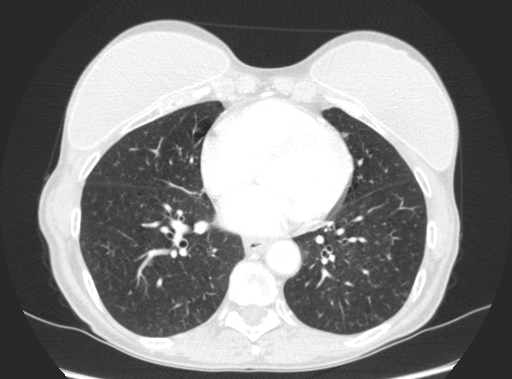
Chest CT, contrast-enhanced, an overview slice, then enlarged views.
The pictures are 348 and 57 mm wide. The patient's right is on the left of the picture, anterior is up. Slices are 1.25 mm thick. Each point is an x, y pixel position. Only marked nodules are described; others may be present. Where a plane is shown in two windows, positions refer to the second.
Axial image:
Two nodules are seen on this slice. (1) 4 mm nodule in the right lower zone, posteriorly, subpleural, at (111, 289). (2) Nodule, 6 mm, in the left lung, anterior, at (345, 136).
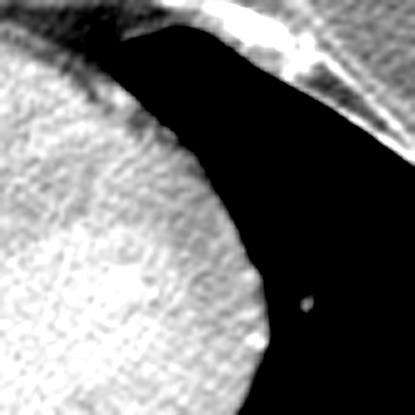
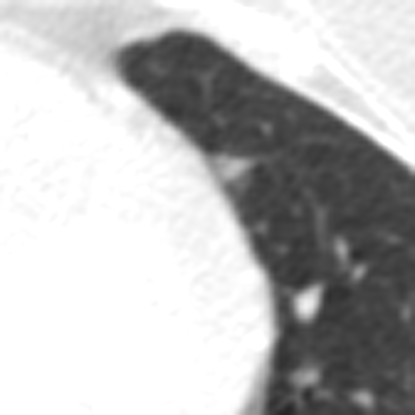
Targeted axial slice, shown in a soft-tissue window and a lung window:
A nodule is seen in the left lung; it measures about 6 mm on this slice. Location on the image: (233, 173).
Conclusion: Multiple pulmonary nodules in both lungs.